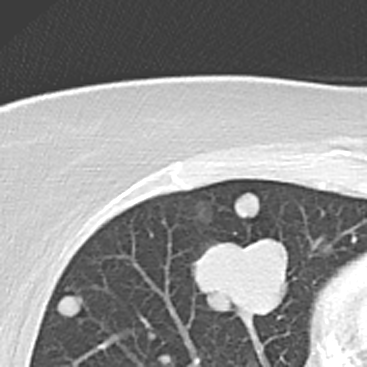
Thoracic CT, magnified transverse slice, lung window.
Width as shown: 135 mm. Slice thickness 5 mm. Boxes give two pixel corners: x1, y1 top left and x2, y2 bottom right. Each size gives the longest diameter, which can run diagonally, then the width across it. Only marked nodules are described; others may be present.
Findings: Five lesions are seen on this slice. (1) Nodule, 8 mm, close to the pleura, within x1=60 y1=294 x2=82 y2=316. (2) Nodule, 5 mm, surrounded by aerated lung, within x1=143 y1=332 x2=156 y2=341. (3) 5 mm nodule, within x1=160 y1=355 x2=171 y2=364. (4) Solid mass, 35 by 29 mm, subpleural, within x1=195 y1=243 x2=287 y2=312. (5) 10 by 9 mm nodule, close to the pleura, within x1=236 y1=193 x2=258 y2=217.
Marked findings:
Five pulmonary lesions, the largest 35 mm on this slice.